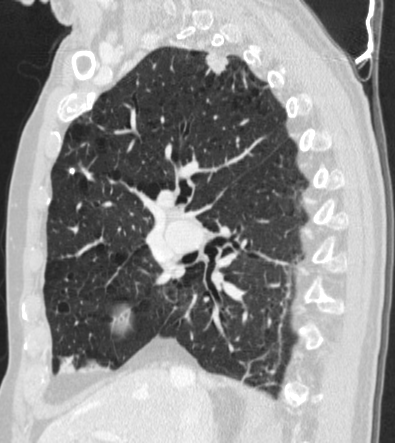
CT of the chest with intravenous contrast, sagittal reformatted image, lung window (level -450, width 1500 HU).
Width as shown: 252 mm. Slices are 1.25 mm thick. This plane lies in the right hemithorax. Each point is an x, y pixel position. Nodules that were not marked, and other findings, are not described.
Description: Solid nodule in the right upper lobe, posteriorly, about 16 x 15 mm. It lies at (217, 61).
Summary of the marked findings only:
Solid nodule in the right upper lobe, 16 mm.